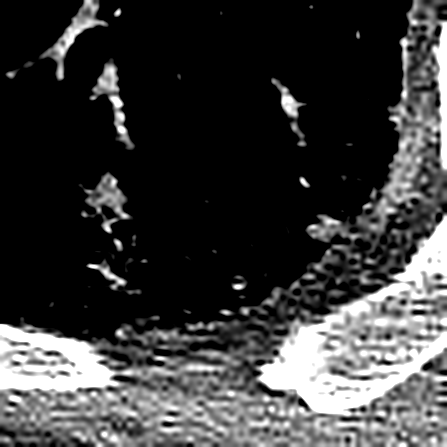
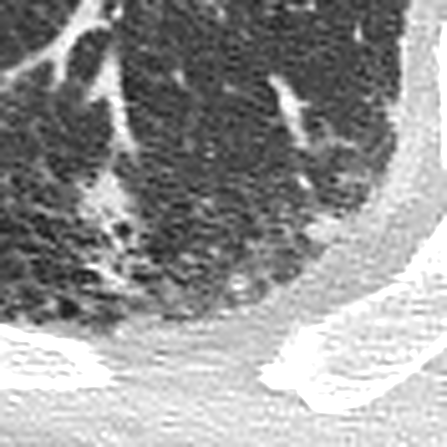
CT of the chest, transverse slice, magnified, shown in a soft-tissue window and a lung window.
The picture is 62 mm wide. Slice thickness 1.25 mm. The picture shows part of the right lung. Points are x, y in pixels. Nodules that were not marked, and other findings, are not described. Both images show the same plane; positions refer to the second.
- Findings: Three nodules are seen on this slice. (1) 8 by 5 mm solid pulmonary nodule in the right lung, at (114, 200). (2) 4 mm pulmonary nodule in the right lung, at (243, 285). (3) Pulmonary nodule, 4 mm, in the right lung, at (299, 220).